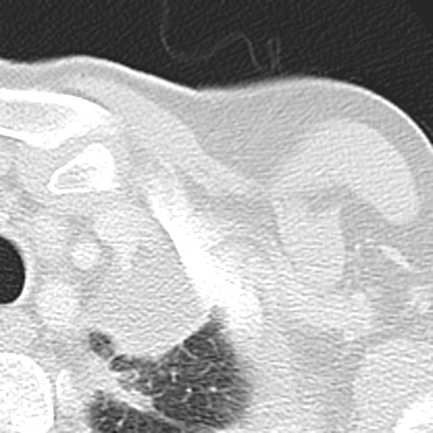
CT of the chest, seven enlarged axial slices from top to bottom, lung window.
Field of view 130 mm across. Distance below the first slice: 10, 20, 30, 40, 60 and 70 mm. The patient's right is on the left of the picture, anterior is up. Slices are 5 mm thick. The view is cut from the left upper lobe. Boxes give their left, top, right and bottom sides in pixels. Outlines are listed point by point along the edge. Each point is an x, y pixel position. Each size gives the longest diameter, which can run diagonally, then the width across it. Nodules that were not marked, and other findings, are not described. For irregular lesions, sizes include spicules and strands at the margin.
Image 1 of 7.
Two lesions are seen on this slice. (1) Solid pulmonary nodule, 18 x 6 mm, in the left lung, against the mediastinum or hilum, outline (90, 353) (96, 381) (112, 394) (126, 399) (120, 378). (2) Solid mass, 35 x 33 mm, in the left upper lobe, within left=94, top=247, right=201, bottom=361.
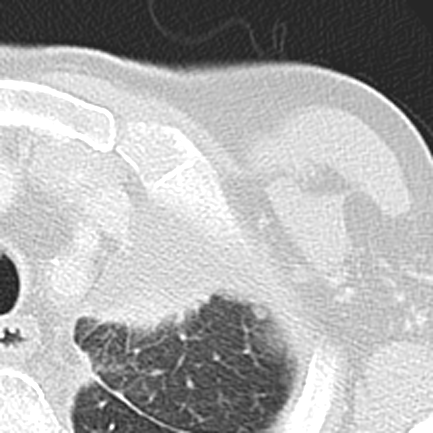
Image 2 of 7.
There is a solid mass in the left upper lobe, measuring about 49 x 38 mm. Location on the image: left=83, top=202, right=244, bottom=326.
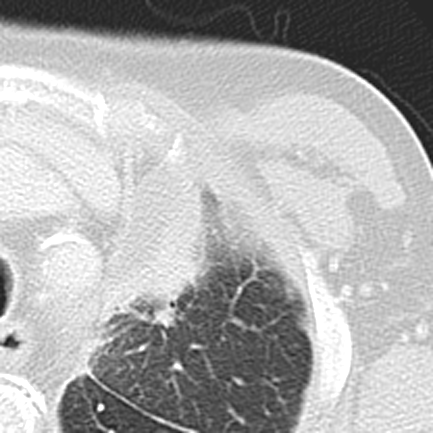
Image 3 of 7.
Solid mass in the left upper lobe, about 53 x 25 mm. Its bounding box is left=104, top=154, right=201, bottom=322.
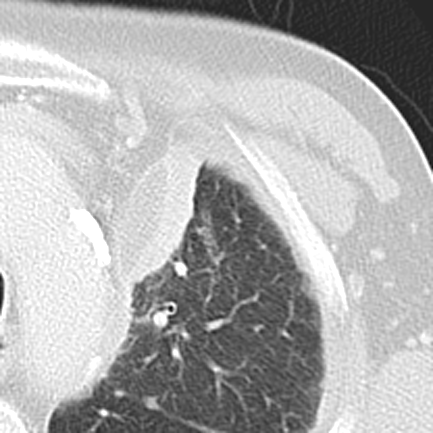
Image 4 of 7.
A solid mass is seen in the left upper lobe; it measures about 40 x 22 mm on this slice. Position: left=123, top=156, right=200, bottom=280.
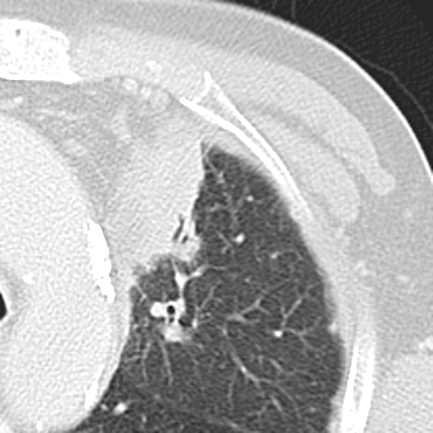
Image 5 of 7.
This slice shows a solid mass of about 57 x 30 mm in the left upper lobe. It lies within left=106, top=129, right=205, bottom=306.
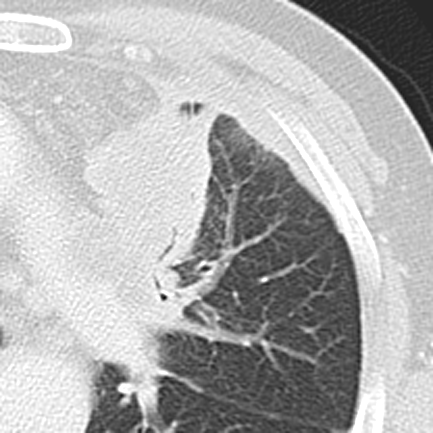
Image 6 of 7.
Oval solid mass in the left upper lobe, about 61 x 36 mm. It is dense throughout, with no ground-glass part. It lies within left=96, top=102, right=215, bottom=297.
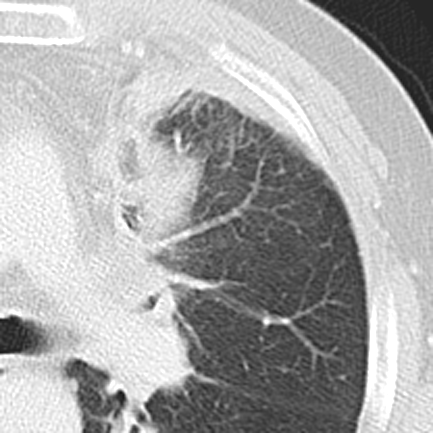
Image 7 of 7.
There is a solid mass in the left upper lobe, measuring about 49 x 26 mm. It lies within left=112, top=79, right=195, bottom=240.
Impression: These slices show two lesions in the left lung.